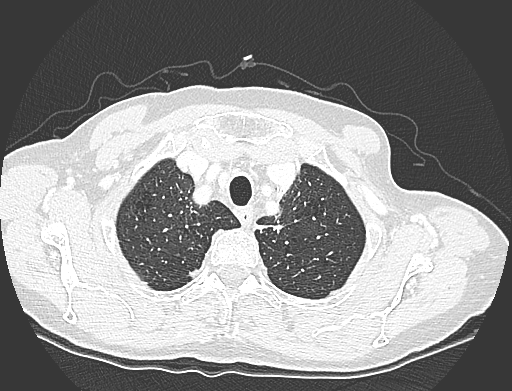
CT of the lungs, contrast-enhanced, six axial slices from top to bottom, lung window (level -600, width 1500 HU).
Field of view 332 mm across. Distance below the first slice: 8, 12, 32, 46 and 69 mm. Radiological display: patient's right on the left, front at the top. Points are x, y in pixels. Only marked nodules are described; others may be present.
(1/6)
A solid nodule is seen in the left upper lobe; it measures about 12 x 4 mm on this slice. Location on the image: (260, 227).
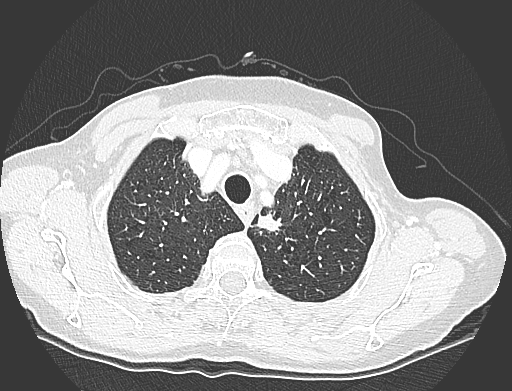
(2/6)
This slice shows a solid nodule of about 14 x 11 mm in the left upper lobe. Location on the image: (267, 222).
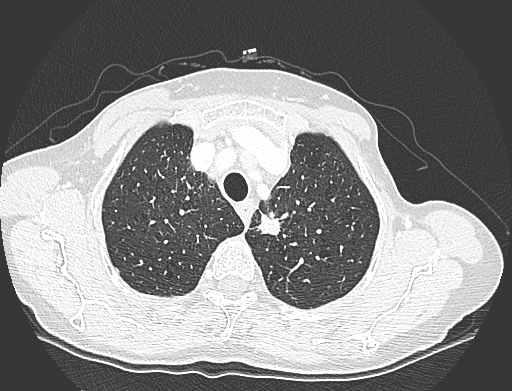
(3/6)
There is a solid nodule in the left upper lobe, measuring about 16 x 14 mm. Location on the image: (268, 226).
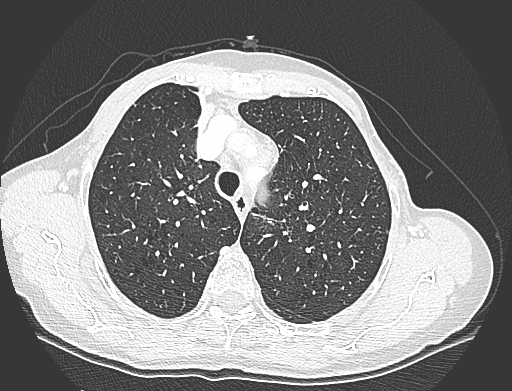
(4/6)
No marked nodule on this slice.
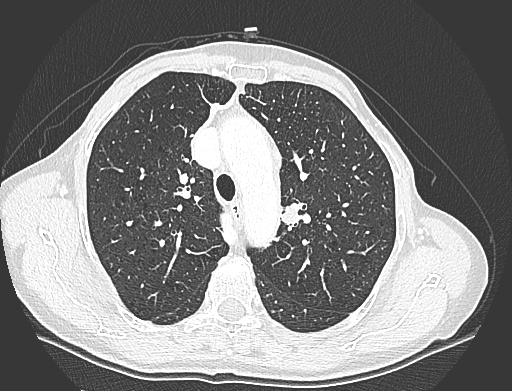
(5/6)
A solid nodule is seen in the left upper lobe, abutting the mediastinal or hilar structures; it measures about 12 x 11 mm on this slice. It lies at (291, 216).
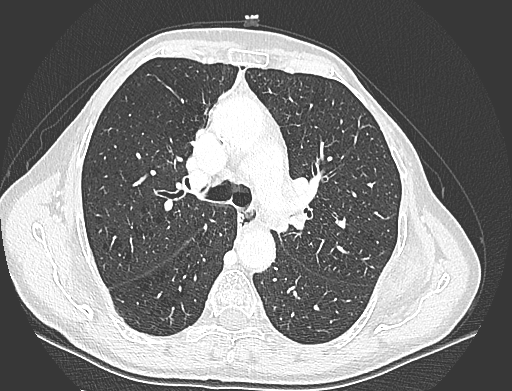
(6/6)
No nodule is marked on this slice.
Summary: Two nodules are seen on these slices in the left lung.